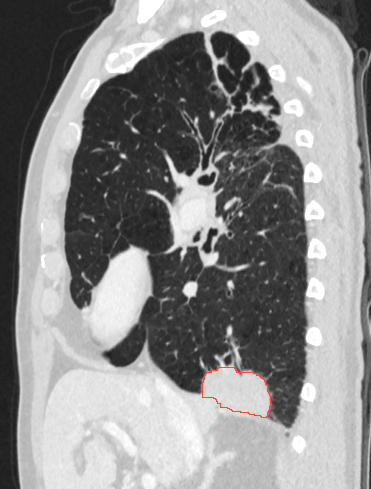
CT of the chest, sagittal reconstruction, lung window settings.
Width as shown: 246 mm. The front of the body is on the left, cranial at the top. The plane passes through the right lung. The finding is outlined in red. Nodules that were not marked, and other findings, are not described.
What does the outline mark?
This plane shows a solid mass of about 48 by 32 mm in the right basal zone.
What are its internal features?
It is dense throughout, with no ground-glass part.